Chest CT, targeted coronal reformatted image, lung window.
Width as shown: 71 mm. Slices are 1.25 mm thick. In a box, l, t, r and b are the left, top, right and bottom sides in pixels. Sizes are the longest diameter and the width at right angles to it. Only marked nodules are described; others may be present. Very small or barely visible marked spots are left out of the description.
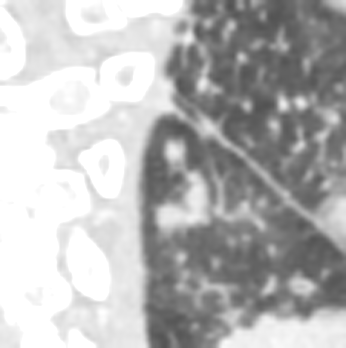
On this image: Solid nodule in the lung, about 5 mm. It is dense throughout, with no ground-glass part. Location on the image: l=166, t=142, r=186, b=161.